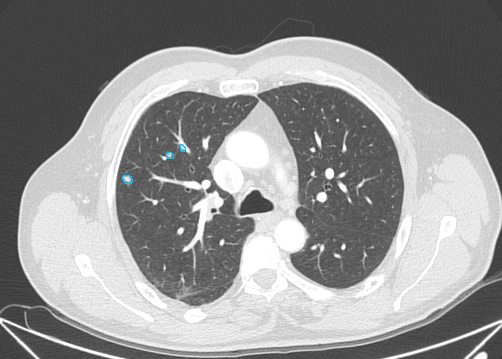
Thoracic CT, axial image, lung window settings.
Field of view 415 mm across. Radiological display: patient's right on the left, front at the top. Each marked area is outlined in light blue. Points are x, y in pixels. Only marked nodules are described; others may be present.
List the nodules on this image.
This slice shows three pulmonary nodules. (1) Nodule, 8 by 6 mm, in the right upper lung, subpleural, at (127, 179). (2) 5 mm nodule in the upper zone of the right lung, at (169, 155). (3) 5 by 3 mm nodule in the right lung, anteriorly, at (182, 148).